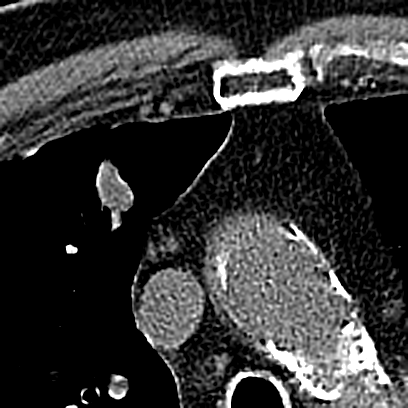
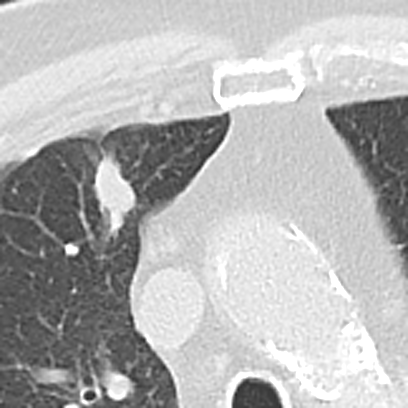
Thoracic CT, magnified axial image, shown in a soft-tissue window and a lung window.
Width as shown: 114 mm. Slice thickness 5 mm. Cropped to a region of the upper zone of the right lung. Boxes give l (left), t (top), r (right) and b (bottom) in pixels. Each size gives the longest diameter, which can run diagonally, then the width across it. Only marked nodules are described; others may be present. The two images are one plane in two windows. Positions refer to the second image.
Findings: This slice shows a solid pulmonary nodule of about 24 x 10 mm in the right upper zone. On the soft-tissue window it remains visible, about 20 HU. It lies within l=96, t=144, r=132, b=228.
IMPRESSION: Right upper zone: solid pulmonary nodule, 24 mm.